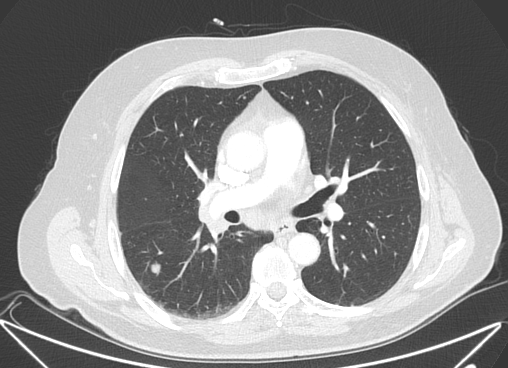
CT of the chest, contrast-enhanced, axial slice through the mid lungs, lung window settings.
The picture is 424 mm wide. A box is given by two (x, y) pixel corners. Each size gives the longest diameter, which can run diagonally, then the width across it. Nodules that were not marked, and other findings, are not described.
Description: Solid nodule in the right mid zone, posterior, about 8 mm. Position: (152, 265)-(160, 272).